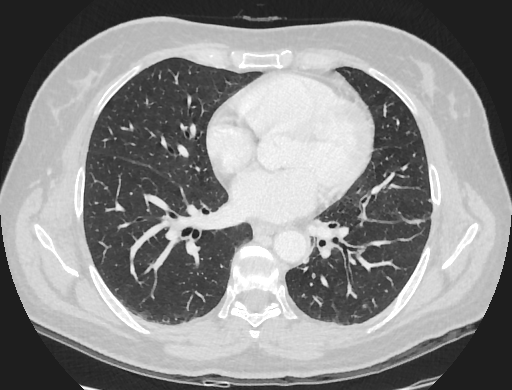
Thoracic CT, contrast-enhanced, an overview slice, then enlarged views.
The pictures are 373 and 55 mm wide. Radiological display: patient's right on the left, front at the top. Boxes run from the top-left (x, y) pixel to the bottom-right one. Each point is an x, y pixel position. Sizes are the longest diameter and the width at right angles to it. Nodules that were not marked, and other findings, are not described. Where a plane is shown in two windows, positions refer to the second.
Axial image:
There is a nodule in the left lung, posterior, subpleural, measuring about 0.4 x 0.3 cm. Location on the image: (364, 306).
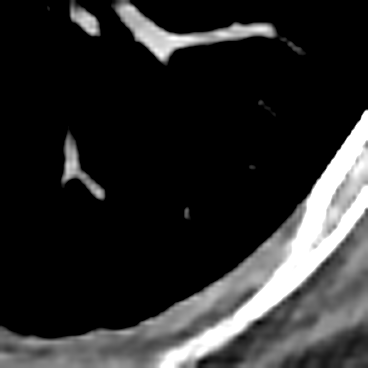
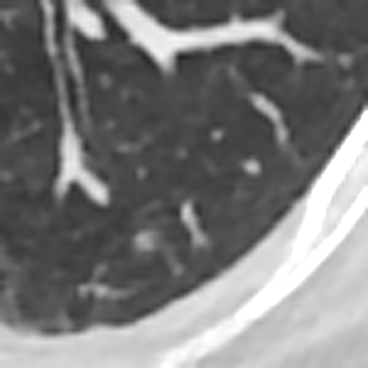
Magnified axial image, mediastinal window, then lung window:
This slice shows a nodule of about 0.4 x 0.3 cm in the lung, peripheral. Distance to the pleura is about 7 mm. Its bounding box is (133, 236) to (156, 254).
Impression: Nodule in the left lung, up to 0.4 cm on these images.